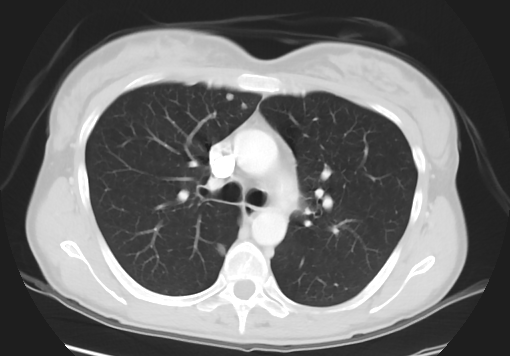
Thoracic CT, contrast-enhanced, transverse slice, lung window (level -450, width 1500 HU).
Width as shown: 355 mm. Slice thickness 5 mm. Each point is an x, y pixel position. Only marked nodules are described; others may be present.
On this image: There are three pulmonary nodules on this slice. (1) 9 by 6 mm solid lung nodule in the right lung, posterior, at (221, 249). (2) Lung nodule, 5 mm, in the right lung, anterior, subpleural, at (230, 97). (3) 6 by 3 mm lung nodule, anteriorly, close to the pleura, at (244, 105).
Impression: Three pulmonary nodules, the largest 9 mm on this slice.